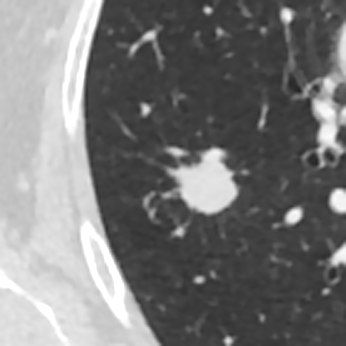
Thoracic CT, axial slice, magnified, lung window (level -500, width 1500 HU).
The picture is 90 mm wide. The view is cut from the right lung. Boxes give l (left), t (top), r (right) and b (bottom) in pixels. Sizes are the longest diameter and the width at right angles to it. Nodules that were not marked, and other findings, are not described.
There is a solid nodule in the right lung, surrounded by aerated lung, measuring about 20 by 15 mm. It is dense throughout, with no ground-glass part. Location on the image: l=168, t=160, r=237, b=215.